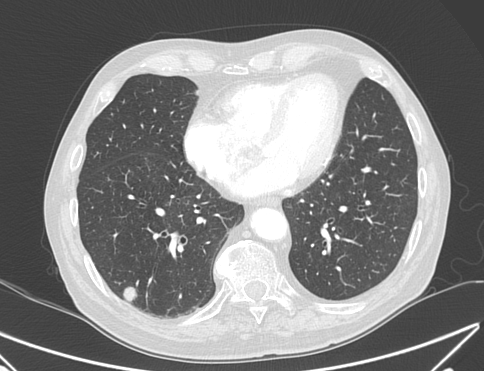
Thoracic CT with intravenous contrast, axial slice at the level of the lower lung zones, lung window (level -600, width 1600 HU).
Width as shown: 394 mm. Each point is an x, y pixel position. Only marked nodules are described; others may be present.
{"findings": "This slice shows a solid nodule of about 11 by 9 mm in the right lower lobe, posteriorly.", "position": "(130, 293)."}